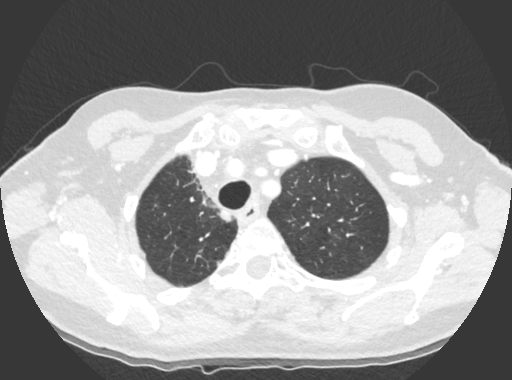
CT of the chest, contrast-enhanced, transverse slice, lung window settings.
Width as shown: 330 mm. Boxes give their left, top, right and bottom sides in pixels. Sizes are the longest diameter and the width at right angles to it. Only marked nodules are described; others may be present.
Solid nodule in the apical zone of the right lung, against the mediastinum or hilum, about 10 x 6 mm. It is dense throughout, with no ground-glass part. It lies within left=219, top=212, right=232, bottom=223.